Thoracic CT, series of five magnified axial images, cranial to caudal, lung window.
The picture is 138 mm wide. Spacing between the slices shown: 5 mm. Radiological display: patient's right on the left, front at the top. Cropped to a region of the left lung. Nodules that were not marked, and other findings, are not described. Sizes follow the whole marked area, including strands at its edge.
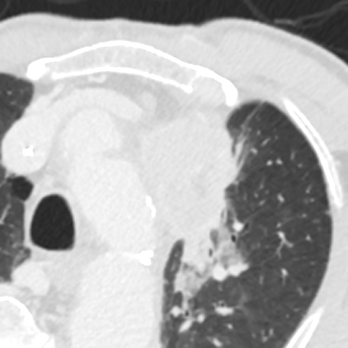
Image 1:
This slice shows a solid mass of about 60 by 38 mm in the left lung. It is dense throughout, with no ground-glass part.
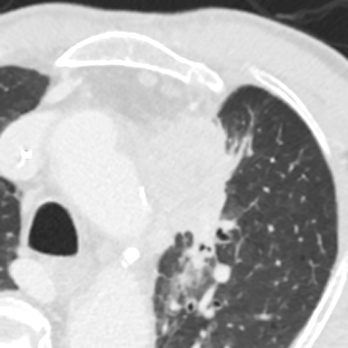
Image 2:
The mass measures about 51 by 37 mm here.
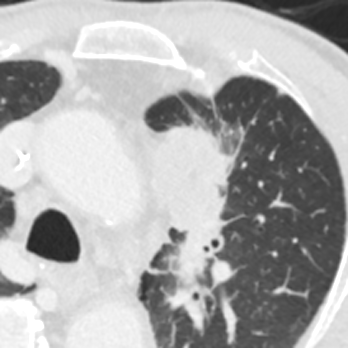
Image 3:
At this level it is about 51 by 29 mm.
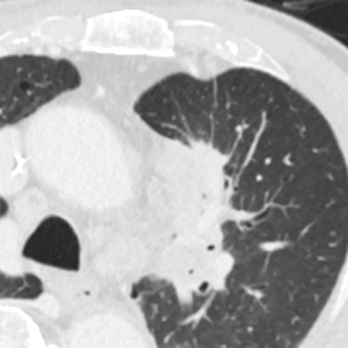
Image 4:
It measures about 37 by 21 mm on this slice. It is larger on the slices above.
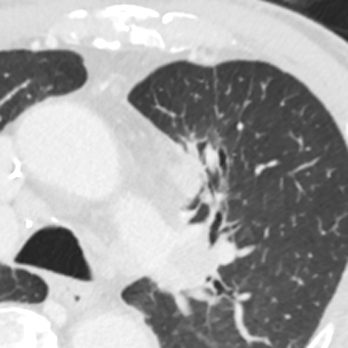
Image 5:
The mass measures about 18 by 14 mm here. It is larger on the slices above.
IMPRESSION: Solid mass in the left lung, up to 60 mm on these images.